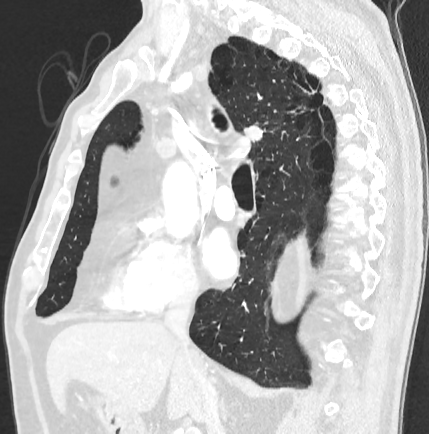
CT of the lungs, contrast-enhanced, sagittal reconstruction, lung window settings.
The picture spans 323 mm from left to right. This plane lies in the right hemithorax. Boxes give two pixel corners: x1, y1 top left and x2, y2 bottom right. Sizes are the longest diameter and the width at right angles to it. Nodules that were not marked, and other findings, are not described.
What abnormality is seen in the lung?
This plane shows a solid pulmonary nodule of about 1.4 x 1.1 cm in the right upper zone.
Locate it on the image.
Position: x1=245 y1=126 x2=262 y2=140.